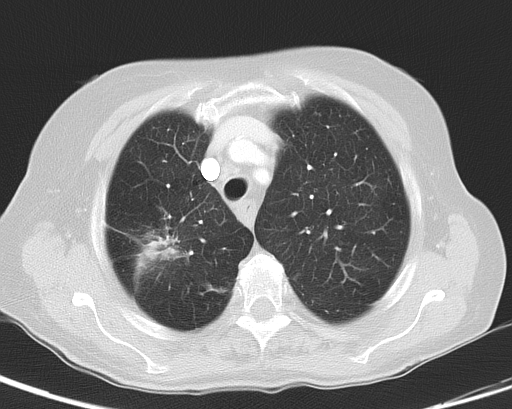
CT of the chest, transverse slice, lung window (level -500, width 1500 HU).
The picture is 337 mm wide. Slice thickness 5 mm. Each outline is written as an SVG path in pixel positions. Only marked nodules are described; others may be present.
FINDINGS: This slice shows a solid lung mass of about 3.3 x 1.8 cm in the right upper lung. Its outline runs through M176 241L173 239H156L143 246L142 254L137 265V271L140 272L150 261L169 260L178 253L173 248Z.